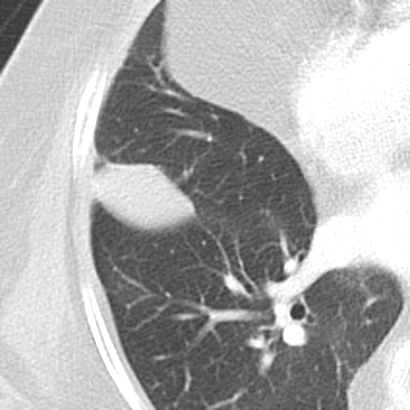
CT of the lungs, axial slice, magnified, lung window settings.
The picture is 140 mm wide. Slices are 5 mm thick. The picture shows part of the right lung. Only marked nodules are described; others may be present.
FINDINGS: There is an oval solid lesion in the right lung, measuring about 37 by 22 mm. It is dense throughout, with no ground-glass part.